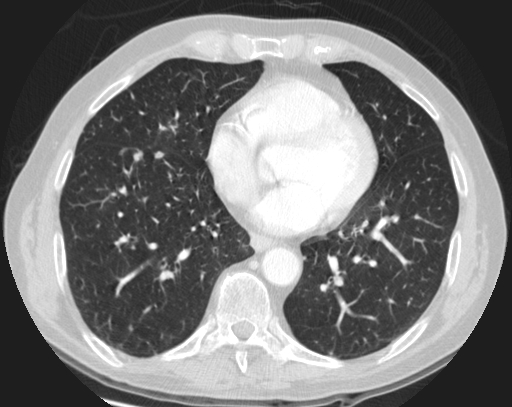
Chest CT, contrast-enhanced, axial slice through the lower lungs, lung window.
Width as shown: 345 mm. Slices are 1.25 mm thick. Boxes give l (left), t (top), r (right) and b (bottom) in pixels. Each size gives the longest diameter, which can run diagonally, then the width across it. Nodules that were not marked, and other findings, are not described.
Findings: This slice shows two pulmonary nodules. (1) Solid nodule, 8 by 6 mm, in the lower zone of the right lung, within l=135, t=151, r=145, b=161. (2) Nodule, 6 mm, in the right lower zone, surrounded by aerated lung, within l=155, t=152, r=163, b=160.
Impression: Two pulmonary nodules in the right lung, the largest 8 mm on this slice.